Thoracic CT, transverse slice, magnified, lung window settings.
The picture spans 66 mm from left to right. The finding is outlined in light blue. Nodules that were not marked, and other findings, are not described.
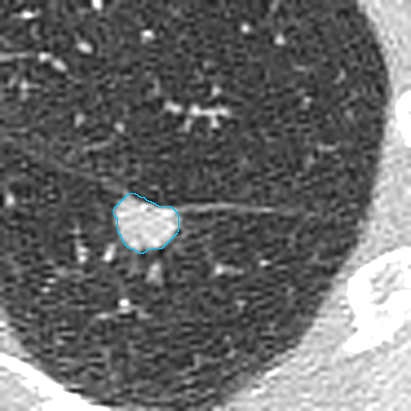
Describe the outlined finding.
A solid nodule is seen in the lung; it measures about 1.0 x 0.8 cm on this slice.